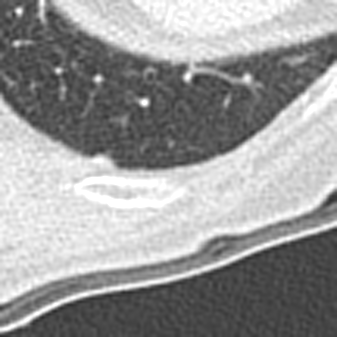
Thoracic CT, magnified transverse slice, lung window (level -600, width 1600 HU).
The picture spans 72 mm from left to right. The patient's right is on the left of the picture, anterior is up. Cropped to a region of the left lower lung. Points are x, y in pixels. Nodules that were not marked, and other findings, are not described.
There is a lung nodule in the lower zone of the left lung, measuring about 4 x 2 mm. It lies at (107, 160).